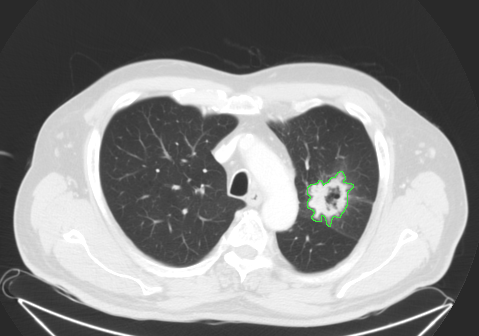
Thoracic CT, contrast-enhanced, transverse slice, lung window settings.
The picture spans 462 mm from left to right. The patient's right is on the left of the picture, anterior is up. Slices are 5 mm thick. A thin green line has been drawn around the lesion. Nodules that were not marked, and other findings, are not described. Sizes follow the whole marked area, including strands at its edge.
There is a lobulated or irregular solid lung mass in the upper zone of the left lung, surrounded by aerated lung, measuring about 53 x 41 mm. A small air space lies inside it, an air bronchogram or a cavity.